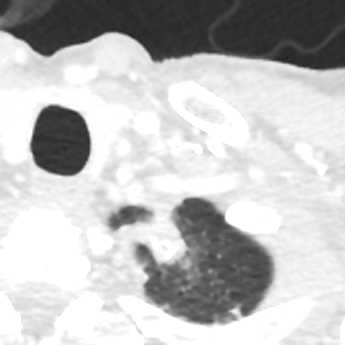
CT of the lungs, series of seven enlarged axial images, cranial to caudal, lung window (level -550, width 1400 HU).
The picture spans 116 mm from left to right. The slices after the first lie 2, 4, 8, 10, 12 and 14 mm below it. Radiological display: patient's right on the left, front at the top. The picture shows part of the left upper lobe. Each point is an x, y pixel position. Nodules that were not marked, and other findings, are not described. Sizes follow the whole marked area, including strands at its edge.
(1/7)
There is a solid nodule in the left upper lobe, abutting the mediastinal or hilar structures, measuring about 20 by 17 mm.
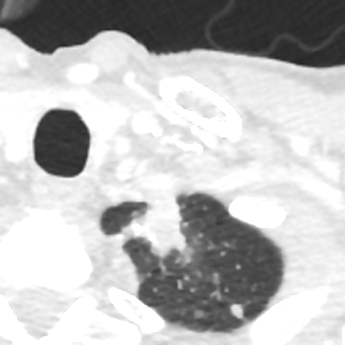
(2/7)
There are two pulmonary nodules on this slice. (1) 22 by 21 mm solid nodule in the left upper lobe, abutting the mediastinal or hilar structures, at (160, 225). (2) Nodule, 5 mm, in the left lung, at (238, 310).
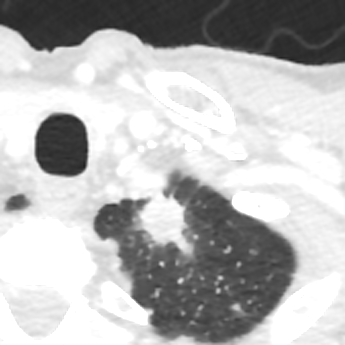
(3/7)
Two nodules are seen on this slice. (1) 23 by 16 mm solid nodule in the left upper lobe, abutting the mediastinal or hilar structures, at (163, 219). (2) Nodule, 3 mm, in the left lung, at (237, 307).
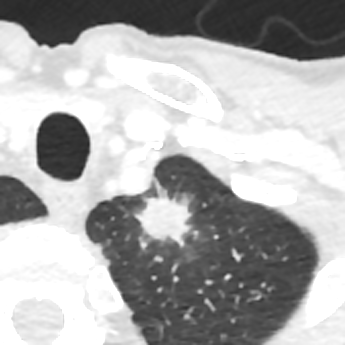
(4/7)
A solid nodule is seen in the left upper lobe, abutting the mediastinal or hilar structures; it measures about 20 by 18 mm on this slice.
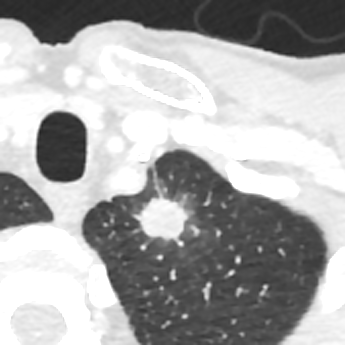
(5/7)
This slice shows a solid nodule of about 16 by 15 mm in the left upper lobe.
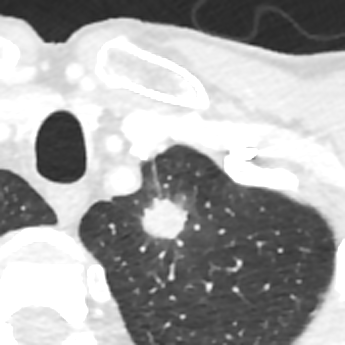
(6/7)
This slice shows a solid nodule of about 16 by 15 mm in the left upper lobe.
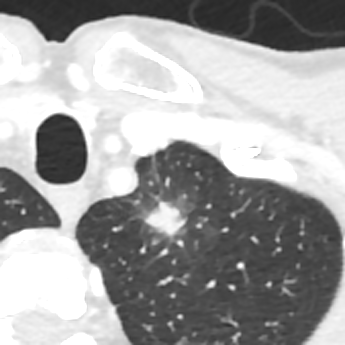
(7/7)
A solid nodule is seen in the left upper lobe; it measures about 13 by 11 mm on this slice.
Conclusion: These slices show two nodules in the left lung.